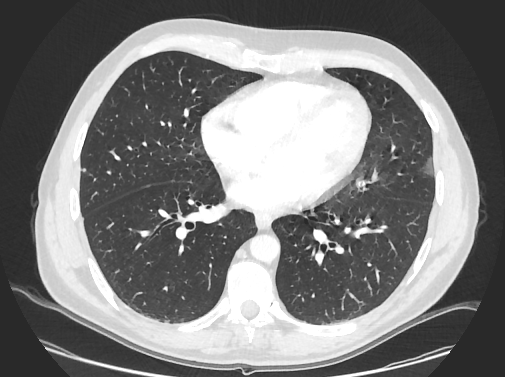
Thoracic CT with intravenous contrast, transverse slice, lung window (level -550, width 1400 HU).
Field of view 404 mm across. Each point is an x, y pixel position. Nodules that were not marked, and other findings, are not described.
- Findings: Nodule in the right lung, about 0.4 x 0.3 cm.
- Position: (84, 170).
- Impression: Right lung: nodule, mean diameter 0.4 cm.